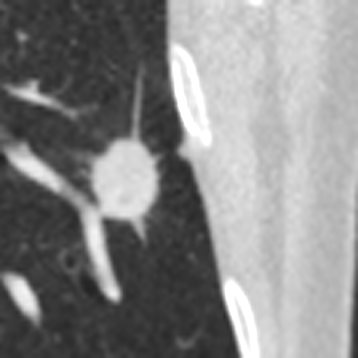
CT of the chest, targeted coronal reconstruction, lung window settings.
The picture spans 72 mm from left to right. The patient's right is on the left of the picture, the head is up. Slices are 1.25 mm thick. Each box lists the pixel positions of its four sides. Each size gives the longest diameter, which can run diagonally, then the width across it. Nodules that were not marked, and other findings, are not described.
Findings: This plane shows a solid nodule of about 1.5 x 1.2 cm in the lung. It is of uniform soft-tissue density and hides the vessels within it. Location on the image: left=97, top=144, right=156, bottom=213.